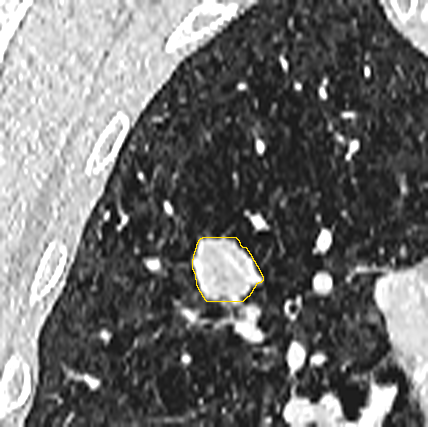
Chest CT, enlarged coronal reformat, lung window.
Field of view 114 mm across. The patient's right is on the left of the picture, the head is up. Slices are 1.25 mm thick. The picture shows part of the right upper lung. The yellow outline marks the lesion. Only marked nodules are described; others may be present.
Description: Solid pulmonary nodule in the right upper zone, about 19 by 18 mm. It is dense throughout, with no ground-glass part.
IMPRESSION: Right upper lung: solid pulmonary nodule, 19 mm.